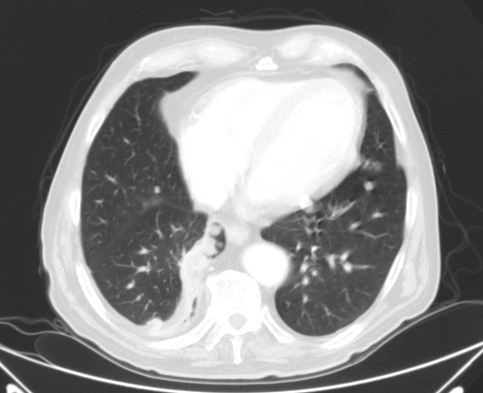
CT of the chest, axial image at the level of the lower lung zones, lung window.
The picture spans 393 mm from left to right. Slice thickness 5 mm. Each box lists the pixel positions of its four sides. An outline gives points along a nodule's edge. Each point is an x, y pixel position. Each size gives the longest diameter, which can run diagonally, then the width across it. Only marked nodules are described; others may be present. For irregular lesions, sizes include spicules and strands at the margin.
On this image: At least two lesions are seen on this slice. (1) 94 by 27 mm elongated, band-like lesion in the right lower lobe, posteriorly, outline (211, 219) (178, 262) (181, 291) (175, 310) (163, 322) (168, 326) (188, 316) (208, 263) (202, 251) (218, 251) (209, 235) (218, 235) (220, 227) (213, 226). (2) Nodule, 7 mm, in the left lower zone, surrounded by aerated lung, within left=365, top=183, right=372, bottom=190.
Conclusion: Multiple pulmonary lesions in both lungs, up to 94 mm here.